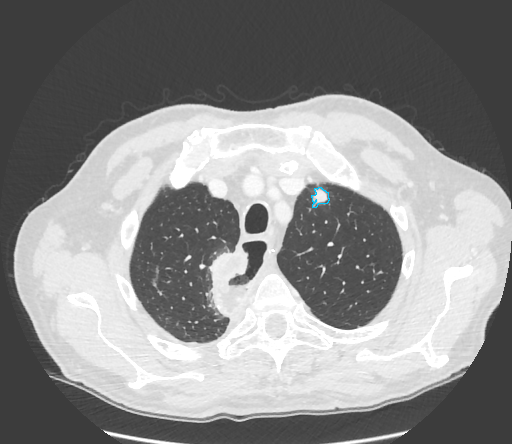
CT of the chest, transverse slice through the upper lungs, lung window.
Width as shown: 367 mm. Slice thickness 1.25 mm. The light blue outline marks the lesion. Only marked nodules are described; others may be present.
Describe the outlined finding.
Cluster of touching nodules or irregular nodule in the left upper zone, anteriorly, abutting the pleura, about 14 x 12 mm.